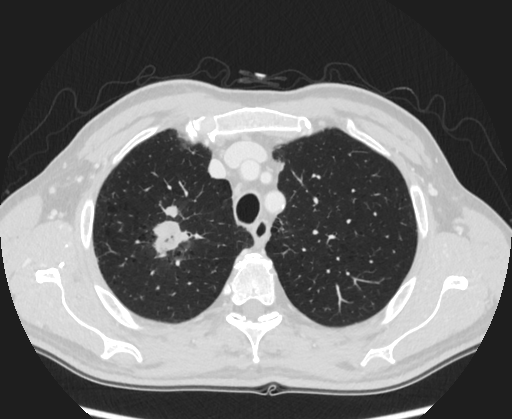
CT of the lungs, axial slice, lung window.
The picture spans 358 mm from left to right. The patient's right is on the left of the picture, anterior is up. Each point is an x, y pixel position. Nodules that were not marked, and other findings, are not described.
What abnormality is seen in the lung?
There is a mass in the right upper lobe, measuring about 25 by 23 mm. It is larger on the slices above.
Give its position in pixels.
Position: (169, 235).